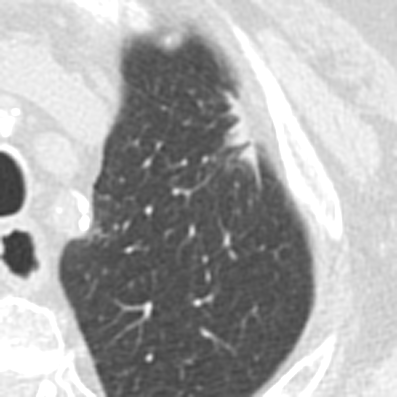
Thoracic CT, series of eight enlarged axial images, cranial to caudal, lung window.
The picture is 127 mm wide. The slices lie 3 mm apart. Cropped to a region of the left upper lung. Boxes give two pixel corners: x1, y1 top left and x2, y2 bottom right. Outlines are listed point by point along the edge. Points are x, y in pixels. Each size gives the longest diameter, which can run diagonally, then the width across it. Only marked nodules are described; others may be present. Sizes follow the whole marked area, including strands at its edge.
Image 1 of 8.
This slice shows a band-like opacity of about 32 by 10 mm in the upper zone of the left lung. This slice passes near its upper edge. It lies within x1=224 y1=91 x2=260 y2=184.
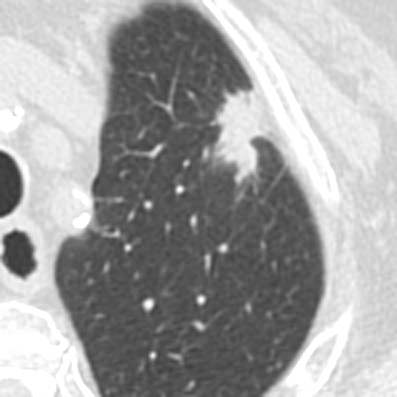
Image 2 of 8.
The mass measures about 30 by 20 mm here. Location on the image: x1=210 y1=91 x2=273 y2=185.
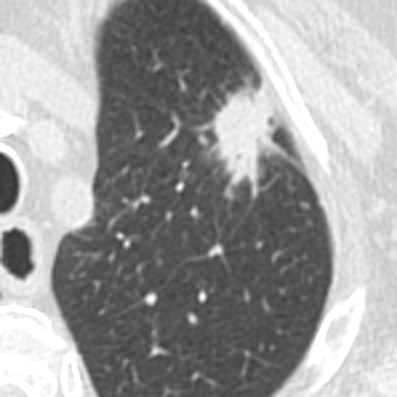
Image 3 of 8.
About 36 by 20 mm here. It is of uniform soft-tissue density and hides the vessels within it. Location on the image: x1=216 y1=75 x2=279 y2=185.
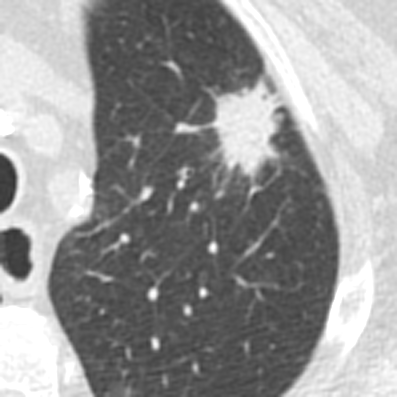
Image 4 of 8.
About 34 by 23 mm here. Its bounding box is x1=216 y1=76 x2=281 y2=180.
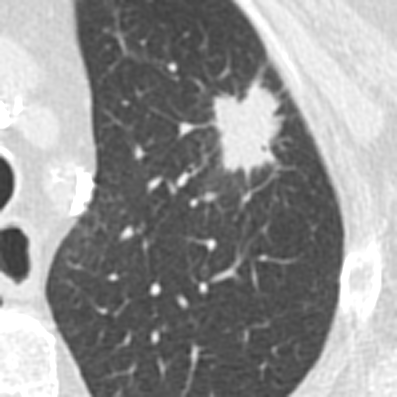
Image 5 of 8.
About 32 by 24 mm here. Location on the image: x1=213 y1=77 x2=284 y2=175.
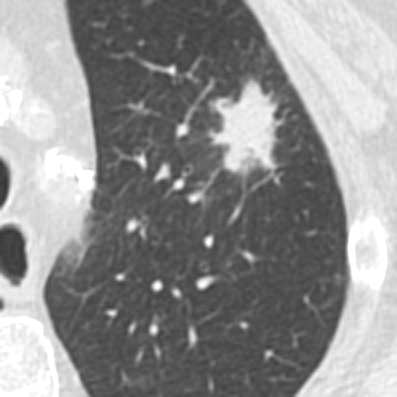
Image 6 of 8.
At this level it is about 31 by 22 mm. Its bounding box is x1=213 y1=78 x2=279 y2=175.
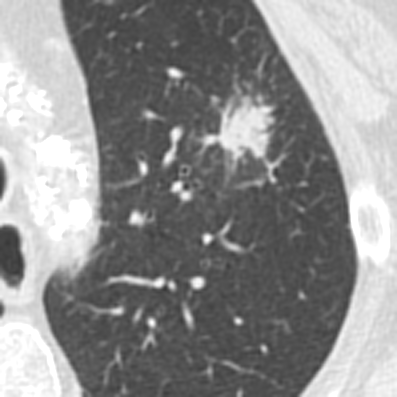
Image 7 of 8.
The mass measures about 23 by 17 mm here. It lies within x1=221 y1=93 x2=276 y2=162.
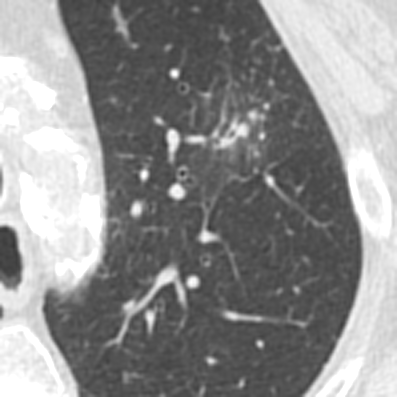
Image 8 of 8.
At this level it is about 17 by 7 mm. It is larger on the slices above. Outline: 260,110 252,109 248,120 240,123 219,145 230,148 248,140 249,128 257,123.
Conclusion: Solid mass in the left upper lung. It measures 32 by 24 mm on its widest slice and 24 mm from top to bottom, volume about 9.5 mL. A lung mass over 3 cm is treated as cancer until proven otherwise and usually needs PET/CT and tissue sampling.